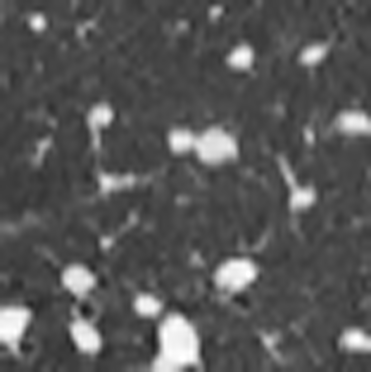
Thoracic CT, targeted sagittal reconstruction, lung window (level -500, width 1500 HU).
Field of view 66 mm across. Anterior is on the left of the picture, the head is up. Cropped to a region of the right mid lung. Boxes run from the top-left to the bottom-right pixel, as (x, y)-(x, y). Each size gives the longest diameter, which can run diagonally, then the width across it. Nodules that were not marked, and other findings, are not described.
FINDINGS: A solid nodule is seen in the right mid zone; it measures about 7 mm on this plane. Its bounding box is (201, 133)-(234, 160).